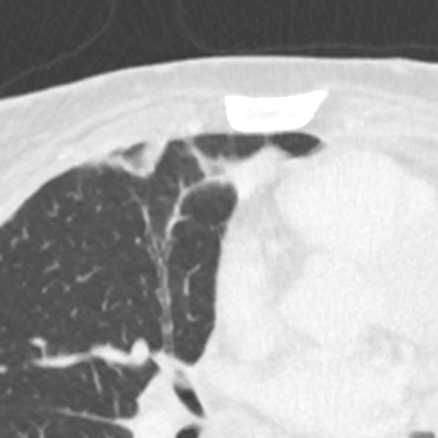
Thoracic CT, axial slice, magnified, lung window (level -600, width 1600 HU).
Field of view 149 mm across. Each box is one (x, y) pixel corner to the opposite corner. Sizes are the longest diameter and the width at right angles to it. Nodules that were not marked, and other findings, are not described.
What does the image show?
A lesion is seen in the lung; it measures about 26 by 16 mm on this slice.
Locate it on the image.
Its bounding box is (219, 145) to (293, 198).